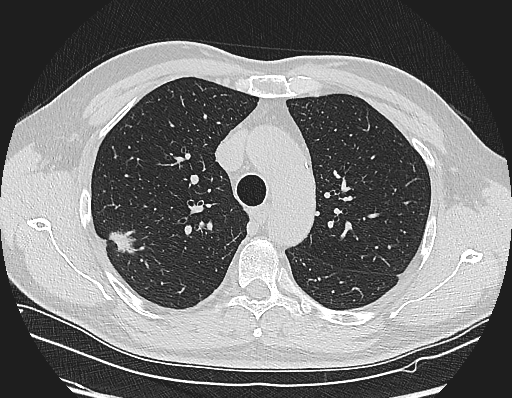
CT of the chest, axial slice, lung window (level -450, width 1500 HU).
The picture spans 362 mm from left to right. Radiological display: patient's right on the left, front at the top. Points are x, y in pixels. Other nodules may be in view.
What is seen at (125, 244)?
Solid nodule in the upper zone of the right lung, about 2.2 x 1.4 cm.